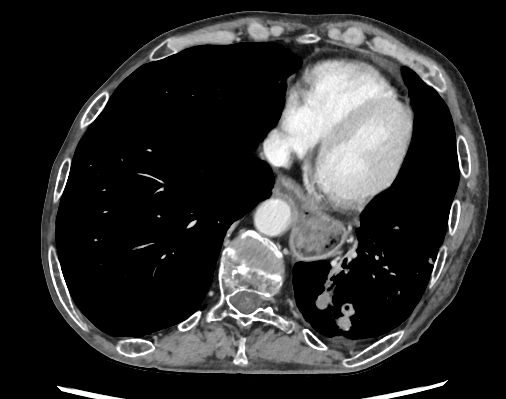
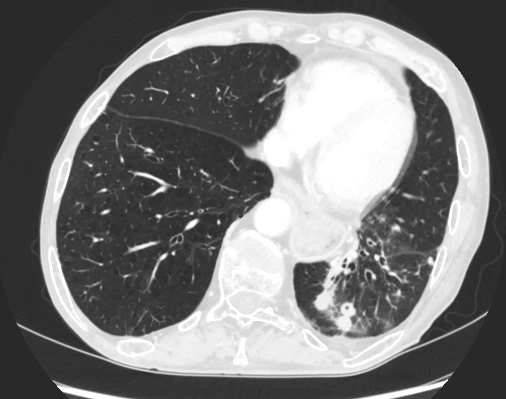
Chest CT, axial image, mediastinal window, then lung window.
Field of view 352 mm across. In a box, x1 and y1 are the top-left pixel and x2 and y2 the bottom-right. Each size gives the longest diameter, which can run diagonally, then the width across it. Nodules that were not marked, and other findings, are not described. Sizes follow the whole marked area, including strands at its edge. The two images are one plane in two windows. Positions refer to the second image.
This slice shows an irregular mass or group of merging nodules of about 53 by 29 mm in the left lung, posterior. It is of uniform soft-tissue density and hides the vessels within it. It is of soft-tissue attenuation, about 50 HU. It lies within x1=313 y1=257 x2=356 y2=331.